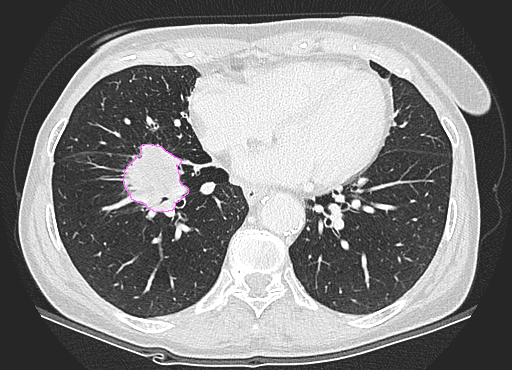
Chest CT, contrast-enhanced, transverse slice, lung window (level -500, width 1500 HU).
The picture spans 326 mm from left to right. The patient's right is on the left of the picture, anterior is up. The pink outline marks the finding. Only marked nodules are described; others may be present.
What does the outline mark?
There is a solid mass in the right lung, measuring about 45 x 38 mm.